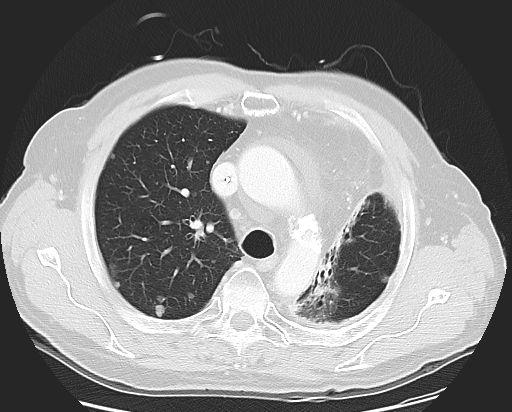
Chest CT, axial image, lung window.
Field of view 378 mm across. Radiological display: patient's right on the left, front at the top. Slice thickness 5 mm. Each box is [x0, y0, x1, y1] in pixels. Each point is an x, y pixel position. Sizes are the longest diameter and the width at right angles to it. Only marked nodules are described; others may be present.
This slice shows seven pulmonary nodules. (1) Nodule, 12 x 8 mm, in the right upper zone, posterior, within [109, 261, 119, 276]. (2) 5 mm nodule in the right upper zone, posterior, at (158, 312). (3) 5 mm nodule in the right upper zone, posteriorly, away from the chest wall, within [187, 293, 193, 298]. (4) Nodule, 3 mm, in the right upper lung, posteriorly, away from the chest wall, at (213, 261). (5) Nodule, 11 x 10 mm, in the left lung, posterior, within [290, 299, 303, 312]. (6) 7 mm nodule in the left lung, posterior, within [323, 294, 330, 302]. (7) Nodule, 6 x 4 mm, in the left lung, posteriorly, away from the chest wall, at (334, 292).